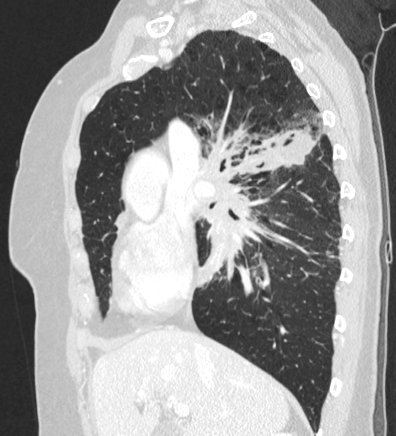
CT of the lungs with intravenous contrast, sagittal reformatted image, lung window settings.
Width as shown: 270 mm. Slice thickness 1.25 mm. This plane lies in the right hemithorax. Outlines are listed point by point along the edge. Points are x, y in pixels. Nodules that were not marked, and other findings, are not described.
- Findings: A solid lung mass is seen in the right lung, posterior; it measures about 5.9 x 2.4 cm on this plane.
- Position: Its edge follows 315,141 307,131 287,131 249,147 260,149 261,153 246,154 234,170 259,171 282,163 302,163.